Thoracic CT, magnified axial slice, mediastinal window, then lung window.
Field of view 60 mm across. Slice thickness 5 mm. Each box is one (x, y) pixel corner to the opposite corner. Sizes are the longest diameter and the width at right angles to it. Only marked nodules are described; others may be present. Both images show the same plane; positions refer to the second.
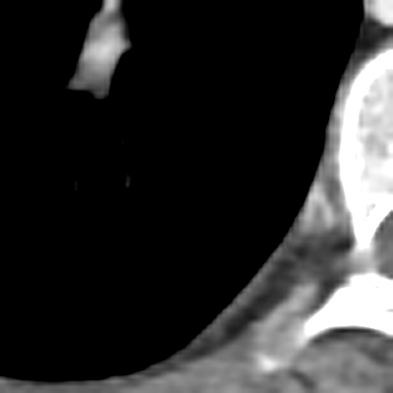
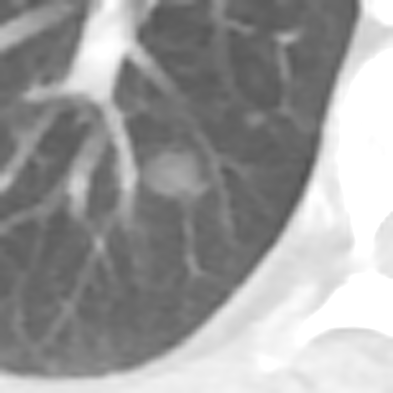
- Findings: Nodule in the lung, surrounded by aerated lung, about 12 x 8 mm.
- Position: Its bounding box is (133, 153) to (213, 208).
- Impression: Nodule in the lung, 12 mm.